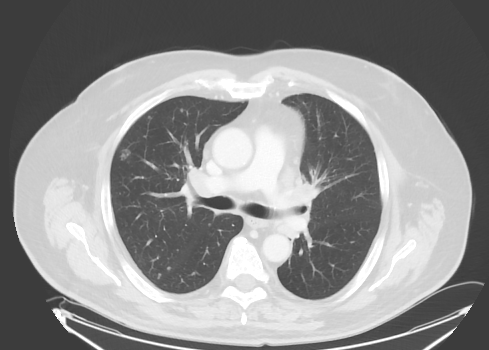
CT of the chest, contrast-enhanced, transverse slice, lung window settings.
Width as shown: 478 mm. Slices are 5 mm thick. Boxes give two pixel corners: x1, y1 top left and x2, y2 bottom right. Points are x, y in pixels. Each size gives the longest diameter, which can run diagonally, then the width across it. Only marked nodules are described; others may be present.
There are four pulmonary nodules on this slice. (1) 1.4 x 0.9 cm nodule in the right lung, peripheral, within x1=120 y1=150 x2=131 y2=160. (2) Nodule, 0.5 x 0.4 cm, in the right lung, posterior, subpleural, at (159, 275). (3) Nodule, 0.4 x 0.4 cm, in the right lung, posteriorly, surrounded by aerated lung, at (169, 268). (4) Nodule, 0.5 x 0.4 cm, in the right lung, anteriorly, at (181, 110).